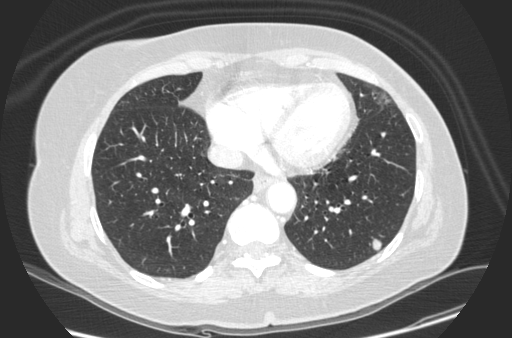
Thoracic CT, axial image, lung window settings.
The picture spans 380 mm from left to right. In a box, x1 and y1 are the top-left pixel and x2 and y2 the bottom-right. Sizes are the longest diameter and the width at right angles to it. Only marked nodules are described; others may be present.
On this image: Solid nodule in the left lower zone, posteriorly, about 8 x 6 mm. It is larger on the slices below. Position: x1=373 y1=240 x2=381 y2=249.